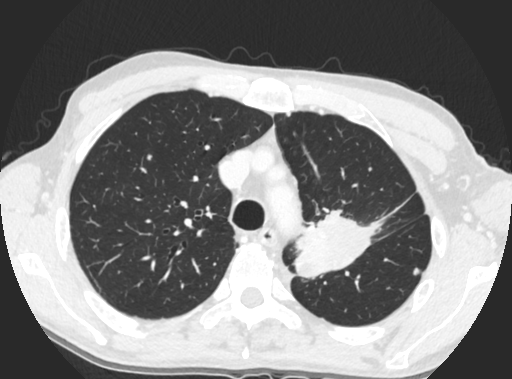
Chest CT, contrast-enhanced, axial slice at the level of the upper lung zones, lung window (level -550, width 1400 HU).
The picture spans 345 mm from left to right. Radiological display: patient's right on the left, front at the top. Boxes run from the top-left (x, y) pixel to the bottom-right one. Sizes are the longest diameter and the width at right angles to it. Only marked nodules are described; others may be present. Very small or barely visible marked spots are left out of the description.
- Findings: A solid mass is seen in the left upper lobe, abutting the mediastinal or hilar structures; it measures about 64 x 37 mm on this slice.
- Appearance: It is dense throughout, with no ground-glass part.
- Position: It lies within (296, 212) to (379, 277).
- Impression: 64 mm solid mass in the left upper lobe.